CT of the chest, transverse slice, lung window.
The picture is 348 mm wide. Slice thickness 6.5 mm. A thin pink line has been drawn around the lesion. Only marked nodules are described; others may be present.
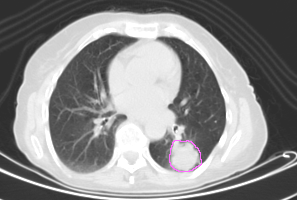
Description: A solid mass is seen in the left lung, posterior; it measures about 40 x 36 mm on this slice. It is of uniform soft-tissue density and hides the vessels within it.
IMPRESSION: Solid mass in the left lung, 40 mm.